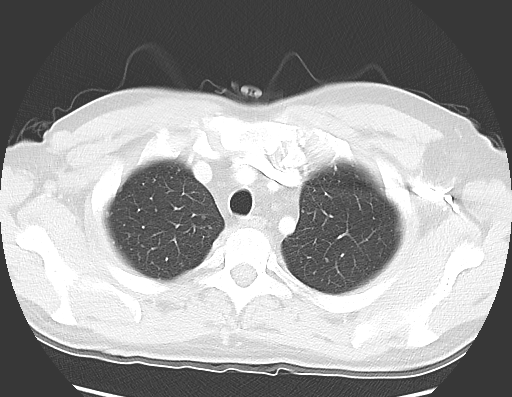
Thoracic CT, axial slice, lung window (level -600, width 1500 HU).
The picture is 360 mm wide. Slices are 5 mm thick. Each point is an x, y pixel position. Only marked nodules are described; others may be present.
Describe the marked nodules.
Two nodules are seen on this slice. (1) Nodule, 4 by 2 mm, in the right apical lung, surrounded by aerated lung, at (203, 217). (2) 4 mm nodule in the left apical zone, posteriorly, surrounded by aerated lung, at (327, 260).